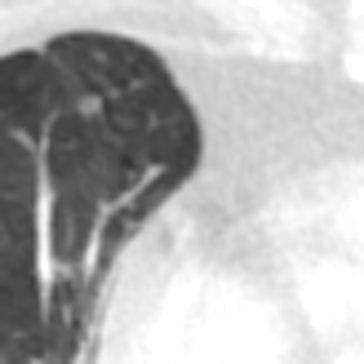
Chest CT, transverse slice, magnified, lung window settings.
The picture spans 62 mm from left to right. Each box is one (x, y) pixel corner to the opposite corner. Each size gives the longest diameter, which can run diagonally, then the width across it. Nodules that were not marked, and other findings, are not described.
FINDINGS: A nodule is seen in the lung; it measures about 4 mm on this slice. Position: (80, 98) to (105, 119).